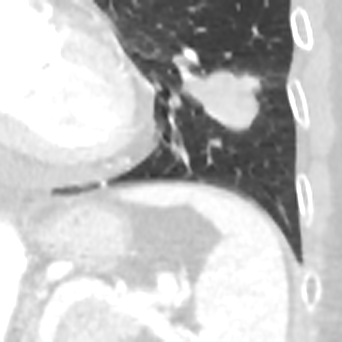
CT of the lungs, magnified coronal reconstruction, lung window (level -500, width 1500 HU).
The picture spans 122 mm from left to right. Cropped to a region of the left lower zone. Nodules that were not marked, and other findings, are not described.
There is a solid nodule in the left lower lung, measuring about 2.8 x 2.2 cm.